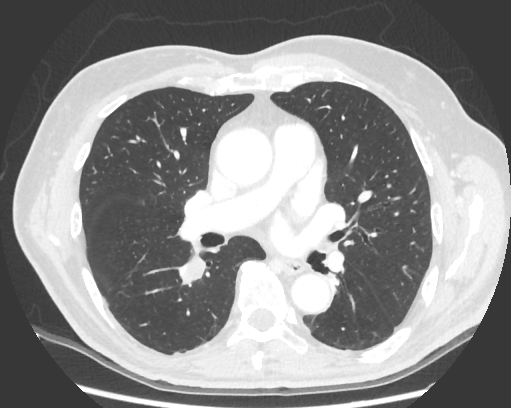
CT of the chest with intravenous contrast, series of six axial images, cranial to caudal, lung window settings.
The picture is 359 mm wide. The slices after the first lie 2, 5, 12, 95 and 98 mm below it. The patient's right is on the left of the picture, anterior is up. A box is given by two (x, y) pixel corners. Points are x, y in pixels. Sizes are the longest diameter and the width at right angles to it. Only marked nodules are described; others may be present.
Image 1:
A solid nodule is seen in the right mid zone, surrounded by aerated lung; it measures about 2.3 x 1.4 cm on this slice. Location on the image: (181, 257)-(206, 284).
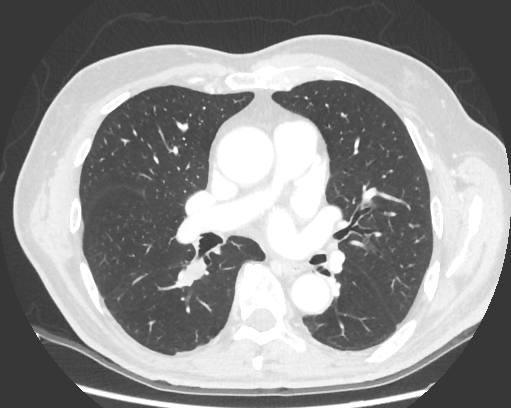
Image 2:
There is a solid nodule in the right mid lung, away from the chest wall, measuring about 2.7 x 1.5 cm. It is dense throughout, with no ground-glass part. Its bounding box is (176, 258)-(206, 288).
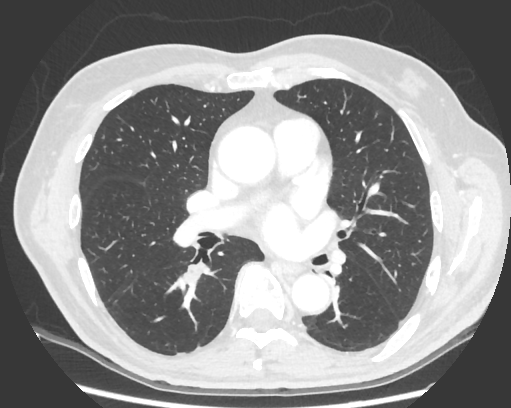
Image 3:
A solid nodule is seen in the right mid lung; it measures about 1.6 x 0.9 cm on this slice. It lies within (182, 268)-(202, 283).
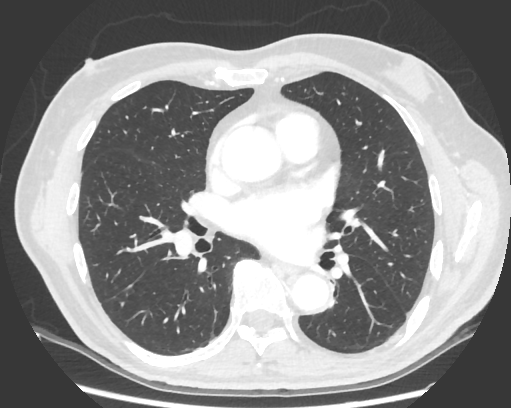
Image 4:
Nodule in the mid zone of the right lung, away from the chest wall, about 0.4 x 0.4 cm. Location on the image: (170, 253).
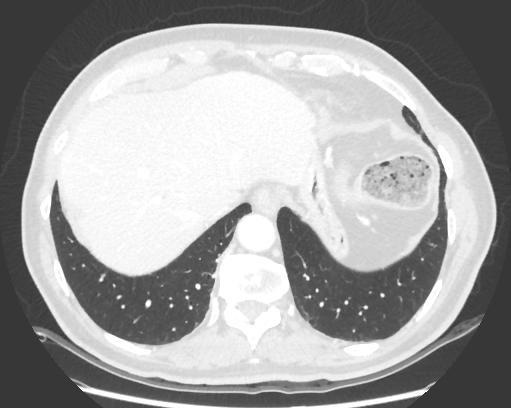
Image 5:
Nodule in the lower zone of the right lung, about 0.4 x 0.4 cm. Location on the image: (102, 275).
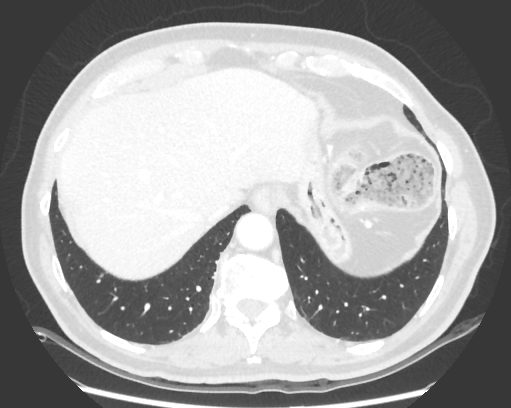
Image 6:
Nodule in the right lower zone, about 0.5 x 0.4 cm. Its bounding box is (99, 273)-(105, 278).
Conclusion: Multiple pulmonary nodules in the right lung.